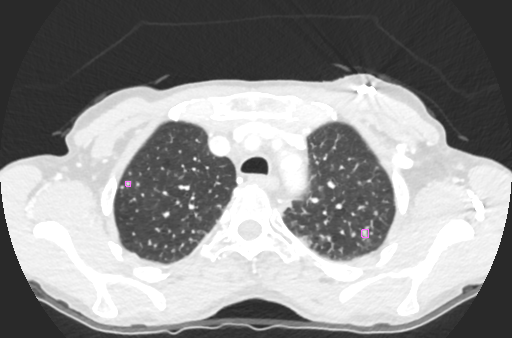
CT of the lungs, contrast-enhanced, transverse slice, lung window settings.
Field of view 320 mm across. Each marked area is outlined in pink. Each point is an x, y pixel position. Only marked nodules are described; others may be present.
On this image: Two nodules are seen on this slice. (1) 0.3 x 0.2 cm nodule in the right upper lung, peripheral, at (127, 183). (2) Nodule, 0.4 x 0.4 cm, in the left upper lung, posteriorly, peripheral, at (365, 232).
IMPRESSION: Two pulmonary nodules, one in each lung, the largest 0.4 cm on this slice.